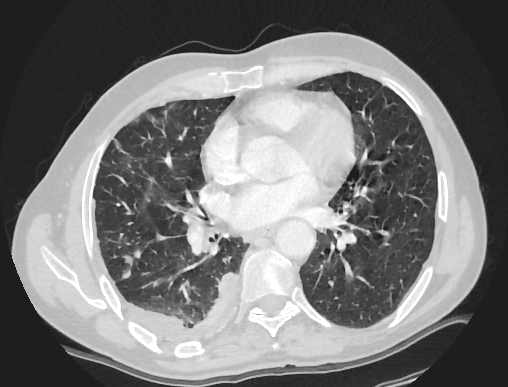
CT of the chest, contrast-enhanced, series of six axial images, cranial to caudal, lung window settings.
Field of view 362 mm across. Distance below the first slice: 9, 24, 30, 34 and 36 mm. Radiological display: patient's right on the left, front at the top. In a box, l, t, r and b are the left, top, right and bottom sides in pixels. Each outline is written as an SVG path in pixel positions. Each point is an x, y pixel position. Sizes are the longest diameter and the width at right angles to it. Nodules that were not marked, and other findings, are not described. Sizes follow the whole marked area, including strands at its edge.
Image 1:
This slice shows at least three lesions. (1) Nodule, 8 mm, in the right lower lung, posterior, peripheral, within l=122, t=269, r=131, b=279. (2) Irregular nodule or cluster of touching nodules, 10 by 7 mm, in the lower zone of the right lung, posteriorly, within l=124, t=250, r=142, b=266. (3) 48 by 19 mm group of merging nodules or irregular mass in the right lower lobe, posterior, outline M237 275L229 272L223 276L221 281L219 282V296L216 300V303L209 314L194 327L206 325L213 322L235 303L239 283V278Z.
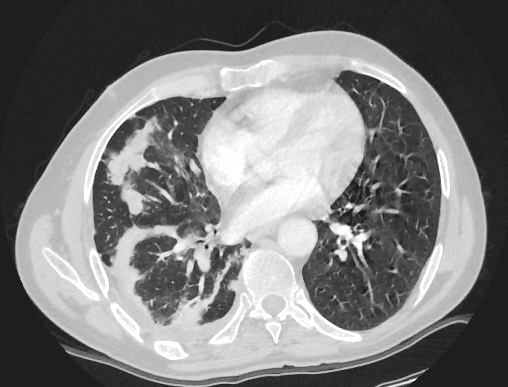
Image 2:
At least three lesions are seen on this slice. (1) Irregular mass or group of merging nodules, 52 by 24 mm, in the right lower lung, outline M150 121L137 131L129 145L111 157L108 168L114 184H122L130 166L134 170L144 166L145 159L140 153L145 149L147 133L153 130Z. (2) 21 by 13 mm lesion in the lower zone of the right lung, within l=123, t=188, r=143, b=214. (3) Irregular mass or group of merging nodules, 39 by 18 mm, in the right lower lobe, posterior, outline M216 293L206 301H200L194 307H186L172 325L183 332L197 329V322L201 317L200 313L204 310V306L213 300Z.
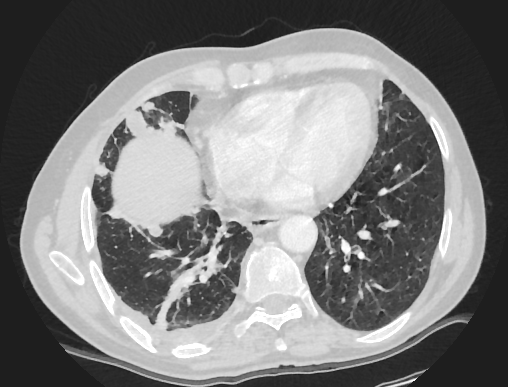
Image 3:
At least two lesions are seen on this slice. (1) Solid lesion, 10 by 8 mm, in the right lower zone, within l=95, t=164, r=109, b=175. (2) 38 by 19 mm irregular mass or group of merging nodules in the right lower lung, within l=126, t=110, r=176, b=136.
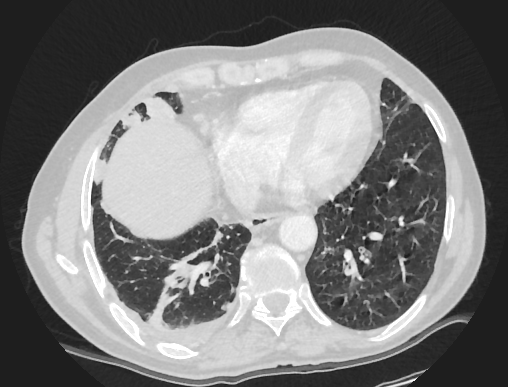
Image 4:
Five nodules are seen on this slice. (1) Solid lesion, 17 by 9 mm, in the lower zone of the right lung, within l=94, t=159, r=108, b=182. (2) 15 by 12 mm lesion in the right lower zone, within l=121, t=110, r=141, b=127. (3) Lesion, 26 by 16 mm, in the right lower zone, within l=143, t=97, r=175, b=118. (4) 8 by 6 mm nodule in the right lower zone, posteriorly, within l=221, t=301, r=230, b=310. (5) 5 mm nodule in the right lower zone, posteriorly, at (233, 290).
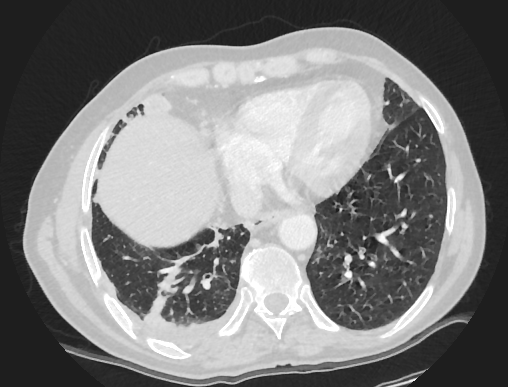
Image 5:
A nodule is seen in the right lower lung; it measures about 4 mm on this slice. Location on the image: (198, 246).
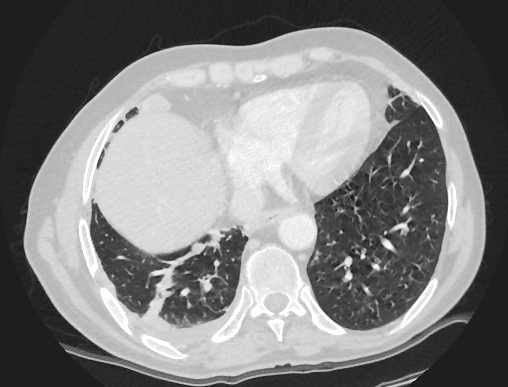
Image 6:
Nodule in the right lower zone, about 10 by 7 mm. It lies within l=192, t=243, r=204, b=253.
Impression: Multiple pulmonary lesions in the right lung.